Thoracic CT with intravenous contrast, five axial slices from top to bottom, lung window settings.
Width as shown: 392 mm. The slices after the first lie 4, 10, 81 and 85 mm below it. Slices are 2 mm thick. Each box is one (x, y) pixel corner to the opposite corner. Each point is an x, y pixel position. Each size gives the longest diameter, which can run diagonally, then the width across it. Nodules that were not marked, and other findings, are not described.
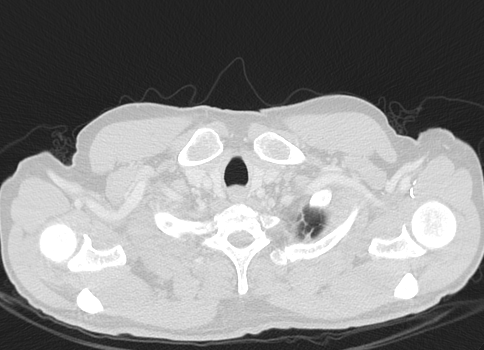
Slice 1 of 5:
This slice shows a solid lung nodule of about 6 mm in the left upper lobe, posterior. It is larger on the slices below. Its bounding box is (305, 233) to (311, 239).
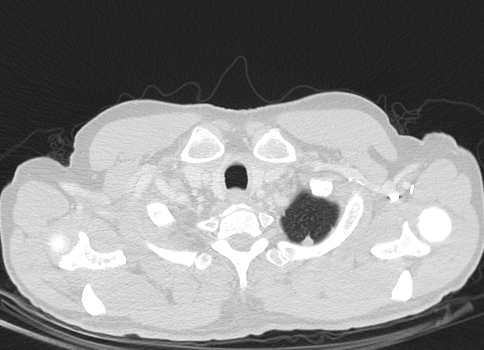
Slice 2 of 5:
There is a solid lung nodule in the left upper lobe, posteriorly, against the costal pleura, measuring about 10 by 8 mm. Position: (302, 236) to (314, 245).
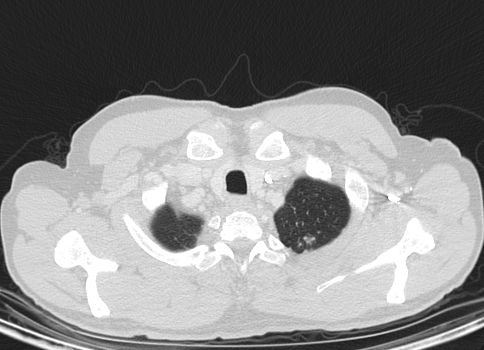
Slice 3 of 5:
Solid lung nodule in the left upper lobe, posteriorly, about 10 by 6 mm. Position: (303, 237) to (314, 243).
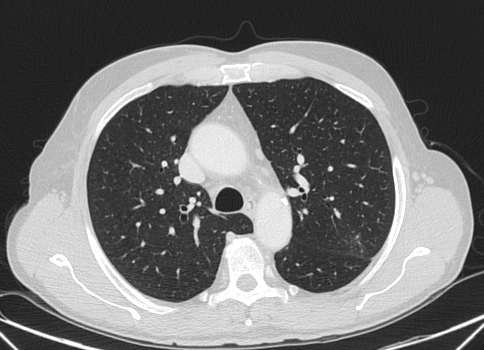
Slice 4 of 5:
There is a lung nodule in the upper zone of the left lung, posteriorly, measuring about 4 mm. Position: (362, 251).
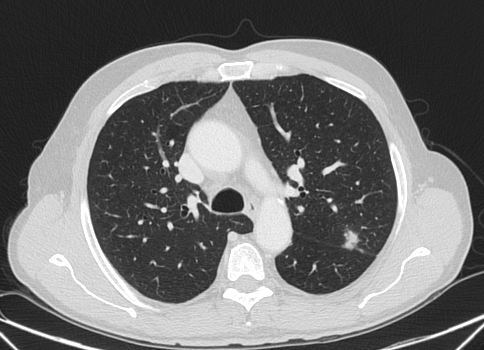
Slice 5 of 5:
Two nodules are seen on this slice. (1) Solid lung nodule, 17 by 16 mm, in the left lung, posterior, within (341, 230) to (360, 250). (2) Lung nodule, 4 mm, in the left upper zone, posteriorly, at (362, 250).
Impression: These slices show multiple nodules in the left lung.